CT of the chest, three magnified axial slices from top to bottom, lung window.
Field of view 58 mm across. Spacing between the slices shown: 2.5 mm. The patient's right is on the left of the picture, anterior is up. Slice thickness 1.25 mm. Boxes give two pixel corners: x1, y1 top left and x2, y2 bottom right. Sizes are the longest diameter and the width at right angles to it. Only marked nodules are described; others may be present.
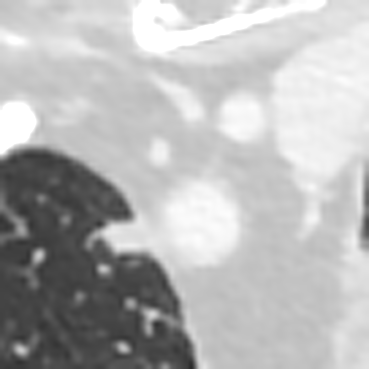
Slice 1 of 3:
This slice shows a solid nodule of about 6 mm in the lung. Position: x1=109 y1=222 x2=146 y2=249.
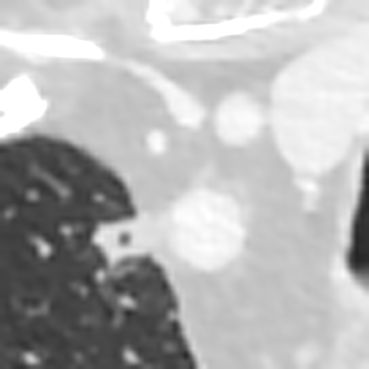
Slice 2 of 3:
An irregular nodule or cluster of touching nodules is seen in the lung, against the mediastinum or hilum; it measures about 8 x 6 mm on this slice. Location on the image: x1=103 y1=223 x2=151 y2=259.
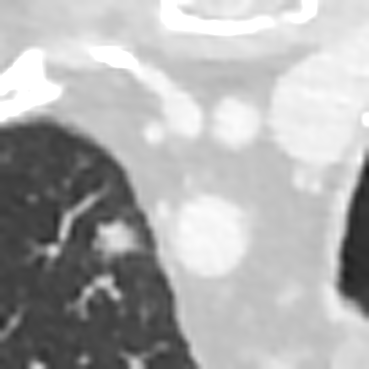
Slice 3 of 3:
There is a solid nodule in the lung, measuring about 4 mm. This slice passes near its lower edge. Its bounding box is x1=109 y1=228 x2=129 y2=249.
Summary: Solid nodule in the lung, up to 8 mm on these images.